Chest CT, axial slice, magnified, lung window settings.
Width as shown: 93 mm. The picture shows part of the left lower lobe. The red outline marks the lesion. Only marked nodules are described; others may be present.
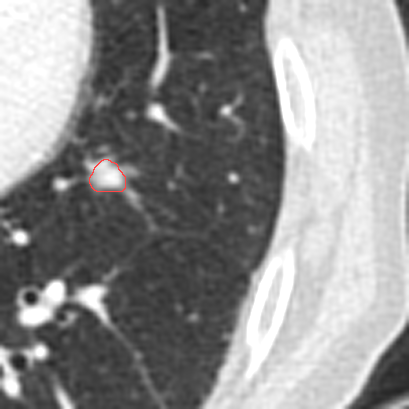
Findings: A solid pulmonary nodule is seen in the left lower lobe; it measures about 8 mm on this slice.